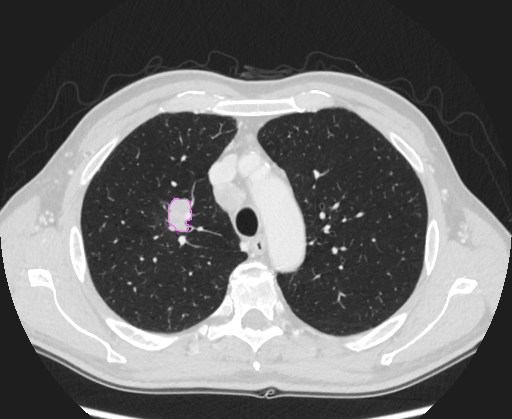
CT of the chest, contrast-enhanced, axial image, lung window.
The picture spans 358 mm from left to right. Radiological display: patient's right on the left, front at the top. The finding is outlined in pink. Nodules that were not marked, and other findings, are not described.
A solid pulmonary nodule is seen in the right upper lobe, away from the chest wall; it measures about 2.3 x 1.7 cm on this slice.